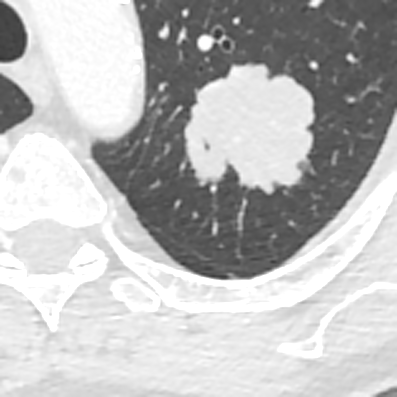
CT of the chest, axial image, magnified, lung window.
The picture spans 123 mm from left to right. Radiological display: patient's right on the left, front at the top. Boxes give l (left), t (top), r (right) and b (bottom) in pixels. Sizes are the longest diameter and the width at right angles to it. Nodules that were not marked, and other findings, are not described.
Findings: There is a solid mass in the lung, peripheral, measuring about 42 by 40 mm. Location on the image: l=186, t=66, r=312, b=191.